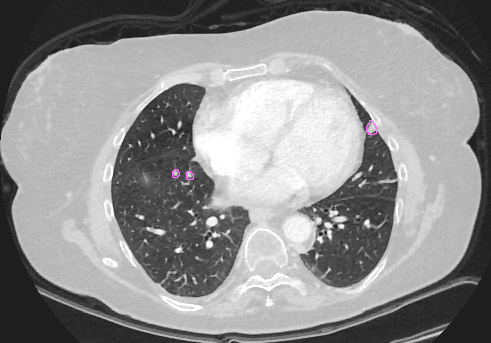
CT of the lungs, contrast-enhanced, axial slice, lung window (level -450, width 1500 HU).
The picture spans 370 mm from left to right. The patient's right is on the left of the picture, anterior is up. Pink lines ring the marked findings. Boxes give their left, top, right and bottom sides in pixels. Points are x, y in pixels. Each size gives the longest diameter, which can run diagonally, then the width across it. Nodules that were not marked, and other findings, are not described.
Findings: This slice shows three pulmonary nodules. (1) 5 mm nodule in the right lower lung, away from the chest wall, at (175, 173). (2) Nodule, 5 mm, in the right lower lung, surrounded by aerated lung, at (189, 175). (3) 10 by 7 mm solid nodule in the left lung, anteriorly, in contact with the chest wall pleura, within left=367, top=121, right=376, bottom=133.
Conclusion: Multiple pulmonary nodules in both lungs, up to 10 mm here.